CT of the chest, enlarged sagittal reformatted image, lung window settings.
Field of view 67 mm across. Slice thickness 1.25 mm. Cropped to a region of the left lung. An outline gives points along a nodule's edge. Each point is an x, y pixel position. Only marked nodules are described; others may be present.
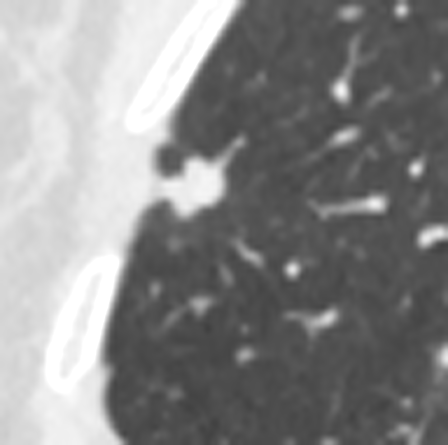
- Findings: Solid pulmonary nodule in the left lung, about 1.0 x 0.8 cm.
- Appearance: It is of uniform soft-tissue density and hides the vessels within it.
- Position: Its outline runs through (226, 167) (194, 159) (181, 178) (166, 181) (179, 218) (192, 218) (220, 200) (231, 182).